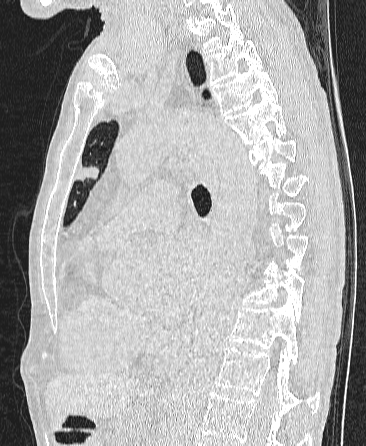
Thoracic CT, sagittal reconstruction, lung window settings.
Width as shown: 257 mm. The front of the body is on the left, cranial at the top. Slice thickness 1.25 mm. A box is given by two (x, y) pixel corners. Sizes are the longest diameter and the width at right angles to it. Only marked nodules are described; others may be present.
Description: Solid nodule in the lung, anteriorly, about 16 by 11 mm. It is of uniform soft-tissue density and hides the vessels within it. It lies within (78, 165)-(99, 180).
IMPRESSION: 16 mm solid nodule in the lung.